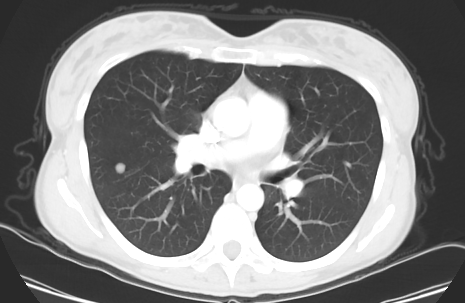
Chest CT with intravenous contrast, axial slice, lung window settings.
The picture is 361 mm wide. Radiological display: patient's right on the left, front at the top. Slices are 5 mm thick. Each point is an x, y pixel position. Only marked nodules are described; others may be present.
On this image: A round pulmonary nodule is seen in the right mid lung, surrounded by aerated lung; it measures about 8 mm on this slice. Position: (120, 168).
Summary: 8 mm pulmonary nodule in the right mid zone.